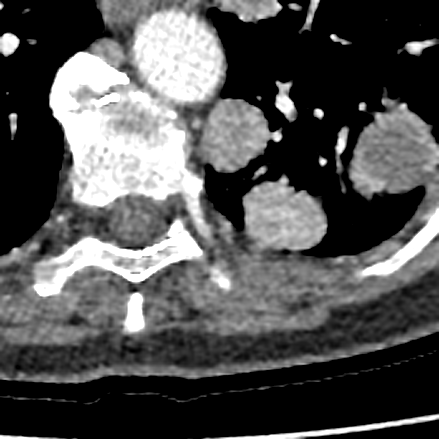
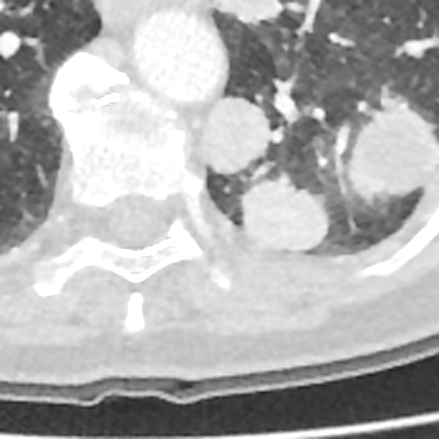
Chest CT, multiplanar views of a nodule.
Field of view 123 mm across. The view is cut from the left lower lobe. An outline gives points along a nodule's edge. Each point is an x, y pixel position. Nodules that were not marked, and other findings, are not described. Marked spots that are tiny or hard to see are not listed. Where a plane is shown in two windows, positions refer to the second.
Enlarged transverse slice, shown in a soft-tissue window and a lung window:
This slice shows at least two nodules. (1) 23 by 18 mm solid nodule in the left lung, outline (225, 95) (207, 114) (197, 155) (202, 165) (213, 173) (229, 176) (255, 159) (264, 147) (269, 127) (261, 109) (253, 101). (2) 26 by 21 mm solid nodule in the left lower lobe, outline (248, 192) (245, 233) (247, 240) (259, 249) (279, 254) (305, 254) (314, 251) (332, 228) (319, 197) (304, 187) (264, 184).
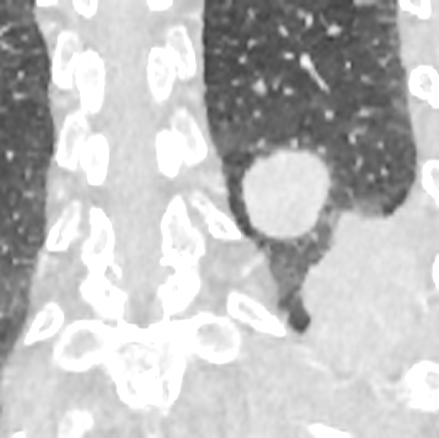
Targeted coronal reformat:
There is a solid nodule in the left lower lobe, measuring about 28 by 24 mm. Its outline runs through (272, 148) (270, 158) (252, 165) (243, 179) (248, 221) (254, 224) (256, 231) (267, 236) (305, 236) (328, 201) (327, 168) (321, 157) (314, 156) (308, 148).
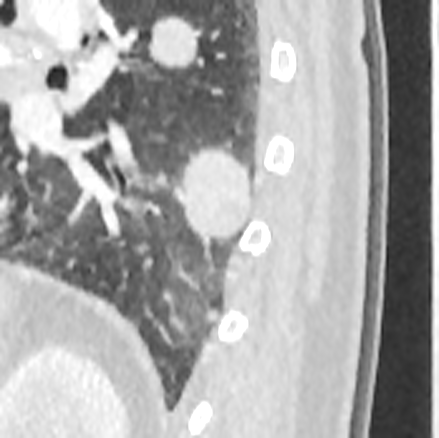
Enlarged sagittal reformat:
This plane shows at least two nodules. (1) Nodule, 15 by 14 mm, in the left lung, outline (163, 18) (152, 32) (152, 56) (163, 57) (168, 66) (189, 66) (196, 56) (198, 37) (193, 24) (182, 18). (2) Solid nodule, 26 by 20 mm, in the left lower lobe, outline (206, 147) (190, 157) (185, 167) (187, 187) (183, 201) (192, 222) (206, 236) (232, 236) (240, 231) (252, 206) (251, 176) (235, 158) (233, 148).
Impression: Multiple pulmonary nodules in the left lung.